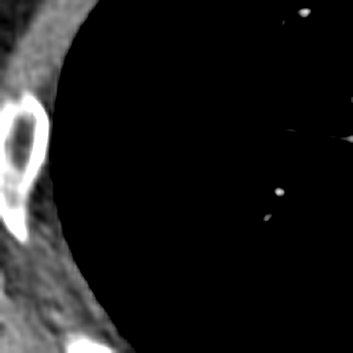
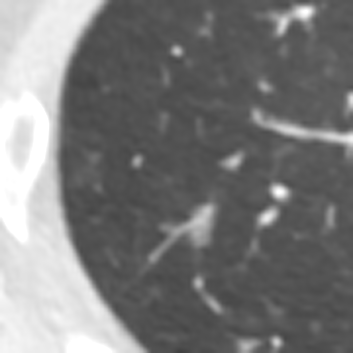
CT of the lungs, enlarged transverse slice, shown in a soft-tissue window and a lung window.
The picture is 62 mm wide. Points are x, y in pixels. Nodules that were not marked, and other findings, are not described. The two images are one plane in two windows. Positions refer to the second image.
{"findings": "Nodule in the lung, surrounded by aerated lung, about 0.5 x 0.4 cm.", "position": "(204, 240).", "impression": "Nodule in the lung, 0.5 cm in average diameter."}